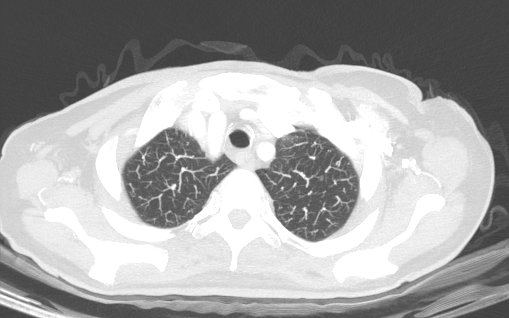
Chest CT, contrast-enhanced, axial MIP over 11 mm, lung window.
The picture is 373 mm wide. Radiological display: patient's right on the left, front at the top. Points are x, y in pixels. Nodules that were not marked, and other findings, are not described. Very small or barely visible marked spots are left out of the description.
- Findings: Pulmonary nodule in the right apical zone, about 0.4 x 0.3 cm.
- Position: It lies at (218, 168).
- Impression: Pulmonary nodule in the right apical lung, 0.4 cm.